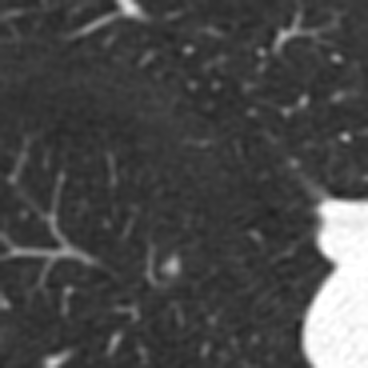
Thoracic CT, three enlarged axial slices from top to bottom, lung window settings.
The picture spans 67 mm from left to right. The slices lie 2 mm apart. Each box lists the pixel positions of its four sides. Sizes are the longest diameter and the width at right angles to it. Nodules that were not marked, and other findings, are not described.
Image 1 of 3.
There is a nodule in the lung, measuring about 0.4 x 0.4 cm. It lies within left=164, top=256, right=183, bottom=279.
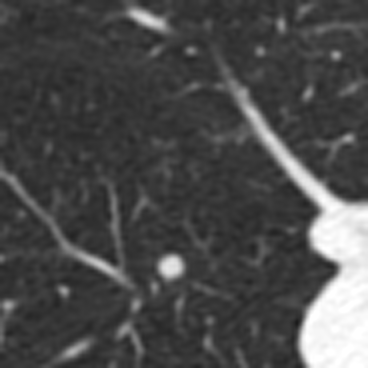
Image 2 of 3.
At this level it is about 0.5 x 0.5 cm. It lies within left=160, top=256, right=187, bottom=281.
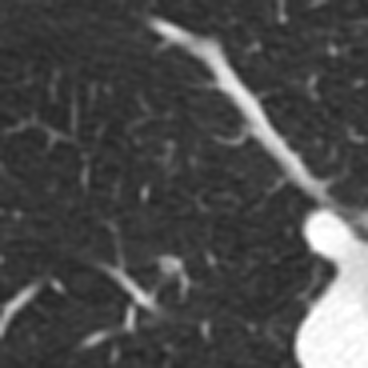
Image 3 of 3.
It measures about 0.5 x 0.4 cm on this slice. Its bounding box is left=156, top=256, right=183, bottom=279.
Summary: Nodule in the lung. It measures 0.5 x 0.5 cm on its widest slice and 5 mm from top to bottom, volume about 91 mm³.